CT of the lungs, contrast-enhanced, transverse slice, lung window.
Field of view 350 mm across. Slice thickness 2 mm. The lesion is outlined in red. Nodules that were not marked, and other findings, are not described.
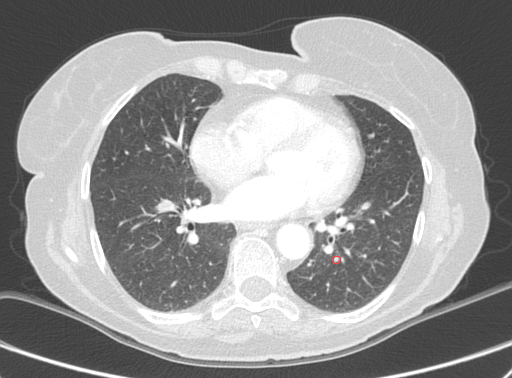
On this image: There is a lung nodule in the left lung, posterior, surrounded by aerated lung, measuring about 0.5 x 0.4 cm.
IMPRESSION: 0.5 cm lung nodule in the left lung.